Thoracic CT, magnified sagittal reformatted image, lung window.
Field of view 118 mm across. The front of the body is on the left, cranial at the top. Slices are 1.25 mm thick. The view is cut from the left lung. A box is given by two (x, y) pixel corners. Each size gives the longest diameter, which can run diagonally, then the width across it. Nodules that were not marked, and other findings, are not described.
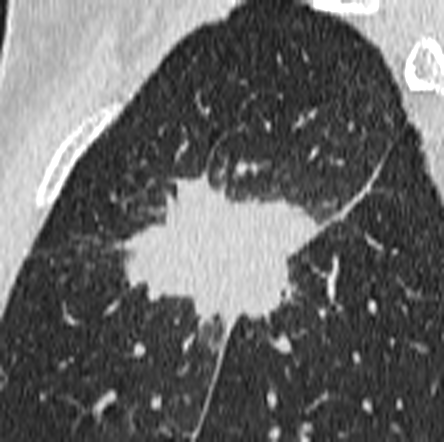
A solid lung mass is seen in the left lung; it measures about 54 x 40 mm on this plane. Position: (120, 174)-(323, 323).